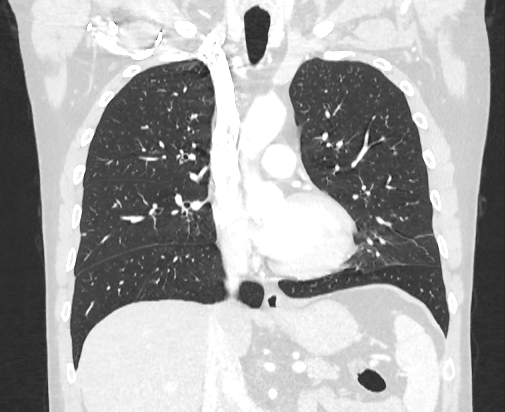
Chest CT, contrast-enhanced, coronal reformat, lung window.
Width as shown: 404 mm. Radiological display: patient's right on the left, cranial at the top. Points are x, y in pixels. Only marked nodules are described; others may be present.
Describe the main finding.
This plane shows a nodule of about 3 mm in the right lung.
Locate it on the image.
It lies at (85, 234).